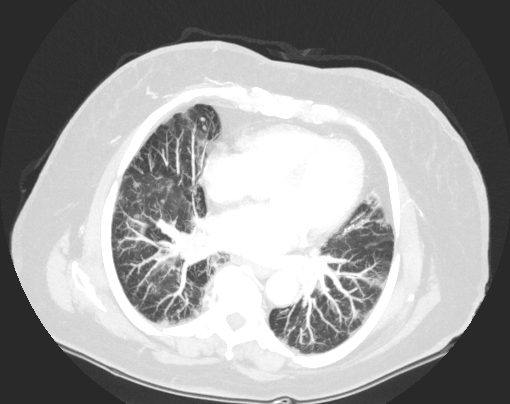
Chest CT with intravenous contrast, axial maximum intensity projection, 11 mm slab, lung window (level -550, width 1400 HU).
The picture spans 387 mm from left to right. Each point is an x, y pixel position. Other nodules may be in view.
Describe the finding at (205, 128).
Pulmonary nodule in the right lung, anterior, about 5 by 3 mm.
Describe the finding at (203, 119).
Pulmonary nodule in the right lung, anteriorly, about 5 mm.